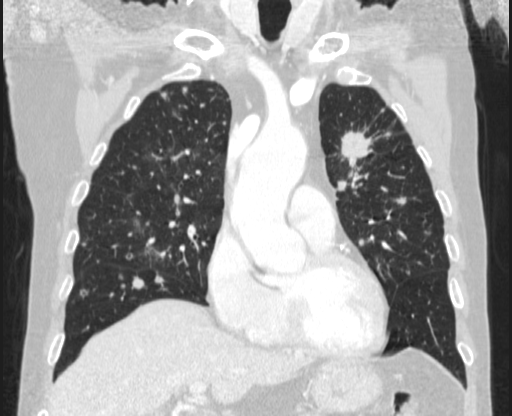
CT of the chest, contrast-enhanced, coronal reformat, lung window.
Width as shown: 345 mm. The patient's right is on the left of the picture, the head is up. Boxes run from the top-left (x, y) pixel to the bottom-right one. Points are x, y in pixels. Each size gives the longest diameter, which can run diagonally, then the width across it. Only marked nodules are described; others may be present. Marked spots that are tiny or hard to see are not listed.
On this image: At least two nodules are seen on this plane. (1) Solid nodule, 10 by 9 mm, in the lower zone of the right lung, within (131, 276) to (144, 287). (2) Nodule, 5 mm, in the upper zone of the right lung, at (164, 94).
IMPRESSION: Multiple pulmonary nodules in the right lung, up to 10 mm here.